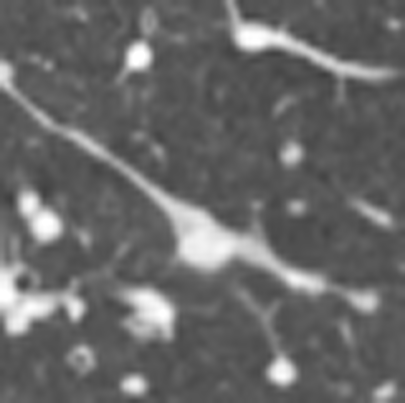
Thoracic CT, targeted coronal reformatted image, lung window settings.
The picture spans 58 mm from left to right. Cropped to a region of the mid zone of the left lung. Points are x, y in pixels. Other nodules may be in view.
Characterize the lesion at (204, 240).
Solid nodule in the mid zone of the left lung, about 1.1 x 0.9 cm.